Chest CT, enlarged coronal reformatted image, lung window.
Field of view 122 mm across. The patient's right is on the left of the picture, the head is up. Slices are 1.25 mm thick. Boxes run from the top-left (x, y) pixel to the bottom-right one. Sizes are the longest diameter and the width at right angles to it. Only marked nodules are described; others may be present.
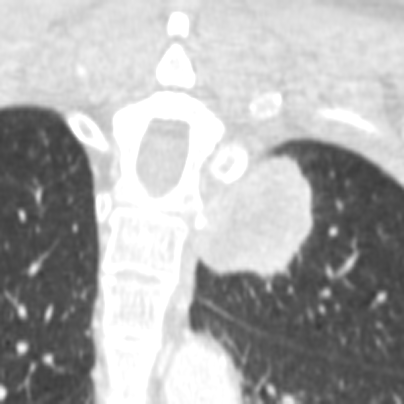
Findings: This plane shows a solid mass of about 4.3 x 3.0 cm in the lung. It is dense throughout, with no ground-glass part. Location on the image: (199, 156) to (313, 280).
IMPRESSION: Solid mass in the lung, 4.3 cm.